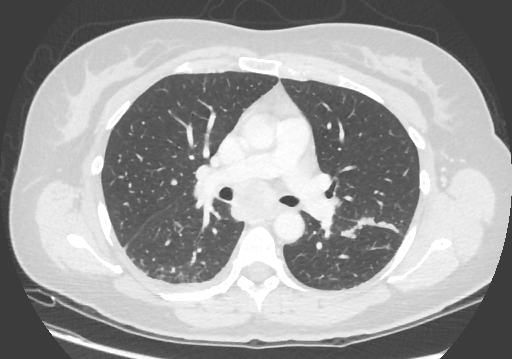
CT of the lungs, contrast-enhanced, transverse slice, lung window settings.
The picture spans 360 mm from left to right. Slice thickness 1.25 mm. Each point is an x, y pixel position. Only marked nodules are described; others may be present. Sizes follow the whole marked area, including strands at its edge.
- Findings: At least two lesions are seen on this slice. (1) 0.5 x 0.5 cm nodule in the right lung, surrounded by aerated lung, at (174, 182). (2) 4.0 x 1.5 cm group of merging nodules or irregular mass in the left lung, close to the pleura, at (350, 234).
- Impression: Multiple pulmonary lesions in both lungs, up to 4.0 cm here.